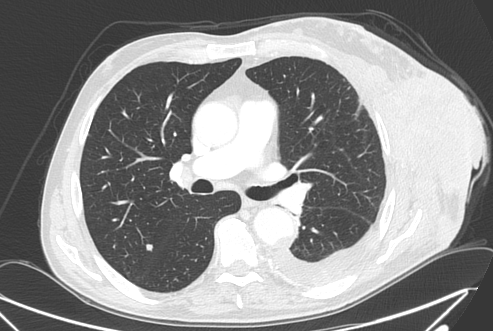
Thoracic CT, contrast-enhanced, transverse slice, lung window.
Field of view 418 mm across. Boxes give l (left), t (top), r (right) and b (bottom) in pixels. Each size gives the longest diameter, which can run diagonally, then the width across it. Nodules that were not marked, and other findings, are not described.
On this image: This slice shows a pulmonary nodule of about 0.7 x 0.6 cm in the right mid zone, posteriorly, away from the chest wall. It lies within l=147, t=244, r=153, b=251.
Impression: Pulmonary nodule in the right mid lung, mean diameter 0.6 cm.